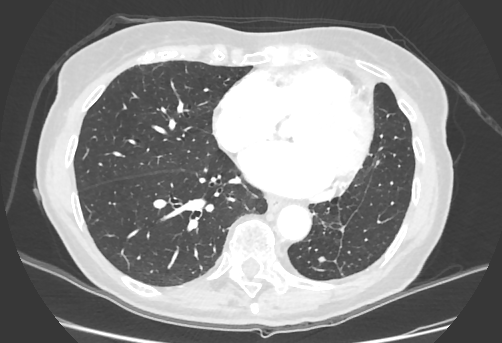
Chest CT with intravenous contrast, axial image at the level of the lower lung zones, lung window.
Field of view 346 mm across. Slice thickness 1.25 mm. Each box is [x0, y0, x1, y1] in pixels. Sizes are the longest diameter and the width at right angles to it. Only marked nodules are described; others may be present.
Description: There is a nodule in the lower zone of the left lung, posterior, measuring about 0.6 x 0.5 cm. Its bounding box is [318, 256, 326, 263].
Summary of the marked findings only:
Lower zone of the left lung: nodule, 0.6 cm in average diameter.